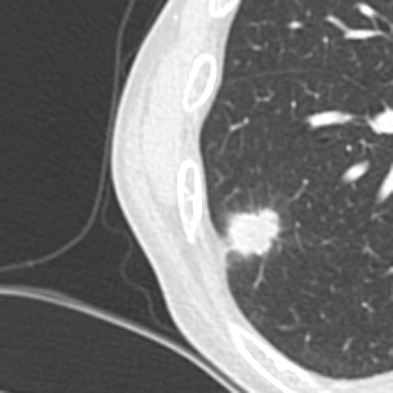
CT of the lungs, targeted transverse slice, lung window.
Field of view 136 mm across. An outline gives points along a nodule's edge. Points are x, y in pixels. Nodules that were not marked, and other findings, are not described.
Solid nodule in the lung, about 23 x 19 mm. It is of uniform soft-tissue density and hides the vessels within it. Its outline runs through 276,213 269,208 250,215 234,215 229,225 231,236 222,241 224,252 266,258 281,239 281,225.